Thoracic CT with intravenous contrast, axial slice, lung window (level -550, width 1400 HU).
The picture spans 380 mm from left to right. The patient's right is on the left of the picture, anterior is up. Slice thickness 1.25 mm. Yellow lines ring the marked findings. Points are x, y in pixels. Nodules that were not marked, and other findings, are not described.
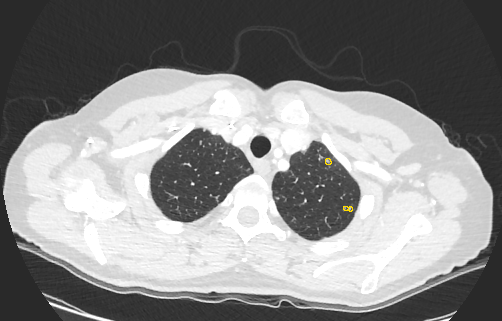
Three nodules are seen on this slice. (1) 4 mm nodule in the left apical zone, anteriorly, close to the pleura, at (327, 161). (2) 3 mm nodule in the left apical lung, close to the pleura, at (345, 208). (3) 3 mm nodule in the left apical lung, peripheral, at (350, 208).